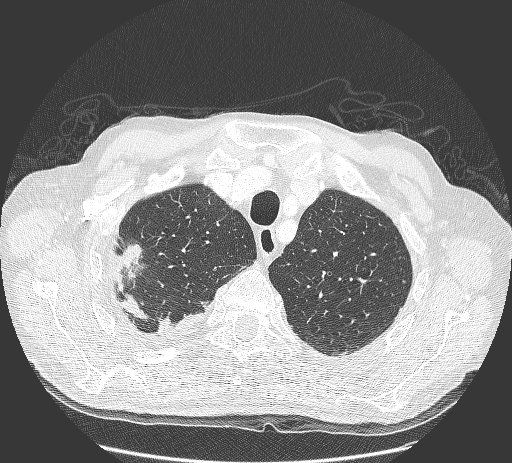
CT of the lungs, contrast-enhanced, axial image, lung window.
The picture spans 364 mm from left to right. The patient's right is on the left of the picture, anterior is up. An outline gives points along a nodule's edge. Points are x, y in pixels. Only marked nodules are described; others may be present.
Findings: Lung nodule in the right upper lobe, subpleural, about 24 by 14 mm. Outline: 129,245 120,259 120,264 122,268 126,271 127,277 133,278 134,277 133,267 139,260 140,248 138,248 135,245.